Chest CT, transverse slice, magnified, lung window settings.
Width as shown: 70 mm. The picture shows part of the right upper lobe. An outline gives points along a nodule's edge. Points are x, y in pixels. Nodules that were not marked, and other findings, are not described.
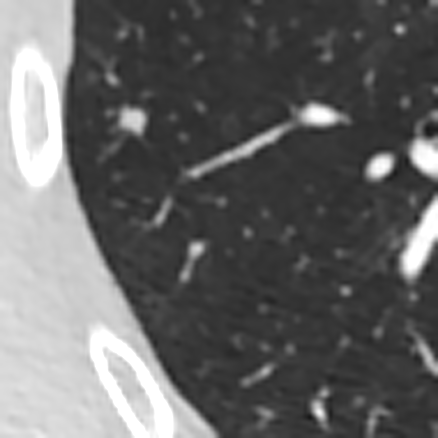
This slice shows a pulmonary nodule of about 5 mm in the right upper lobe, subpleural. Its outline runs through (127, 111) (126, 128) (136, 137) (146, 136) (151, 113).